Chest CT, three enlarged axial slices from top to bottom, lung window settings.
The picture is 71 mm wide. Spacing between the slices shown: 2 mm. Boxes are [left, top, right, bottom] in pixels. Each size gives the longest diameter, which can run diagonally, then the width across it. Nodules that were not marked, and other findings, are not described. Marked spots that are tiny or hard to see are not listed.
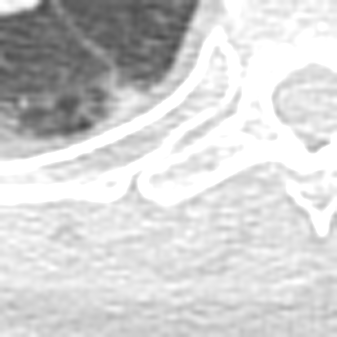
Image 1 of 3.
This slice shows a solid nodule of about 0.8 x 0.4 cm in the lung. Location on the image: [111, 89, 145, 114].
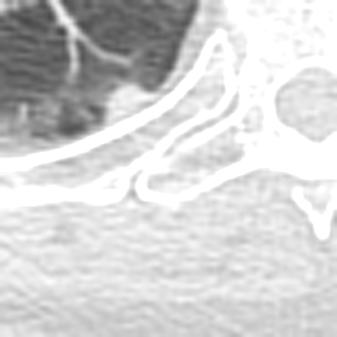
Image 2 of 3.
Solid nodule in the lung, about 1.1 x 0.6 cm. It is of uniform soft-tissue density and hides the vessels within it. It lies within [106, 84, 150, 121].
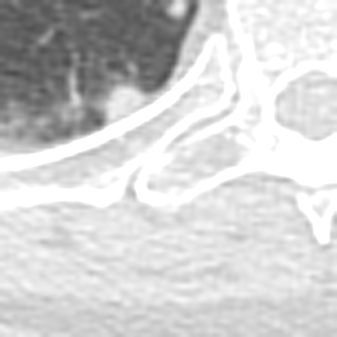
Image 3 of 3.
There is a solid nodule in the lung, measuring about 1.0 x 0.6 cm. Location on the image: [106, 84, 145, 123].
Impression: Solid nodule in the lung. It is 1.1 x 0.6 cm at its widest and spans 8 mm craniocaudally.